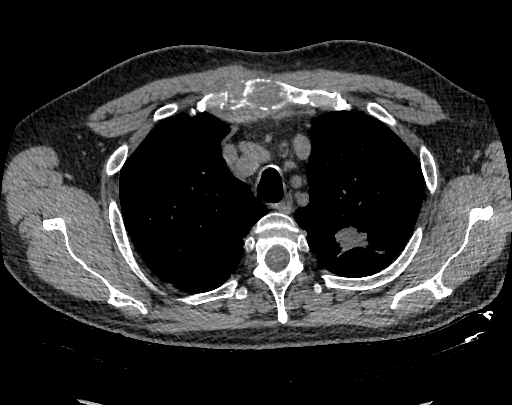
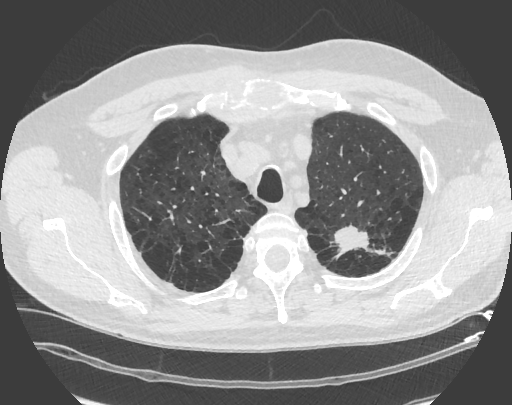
CT of the lungs, transverse slice, shown in a soft-tissue window and a lung window.
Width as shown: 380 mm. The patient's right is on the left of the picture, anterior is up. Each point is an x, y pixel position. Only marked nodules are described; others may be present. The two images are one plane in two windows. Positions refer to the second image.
Findings: Solid mass in the left lung, posteriorly, peripheral, about 3.2 x 2.2 cm. It is of uniform soft-tissue density and hides the vessels within it. Position: (348, 239).
Conclusion: Solid mass in the left lung, 3.2 cm. A lung mass over 3 cm is treated as cancer until proven otherwise and usually needs PET/CT and tissue sampling.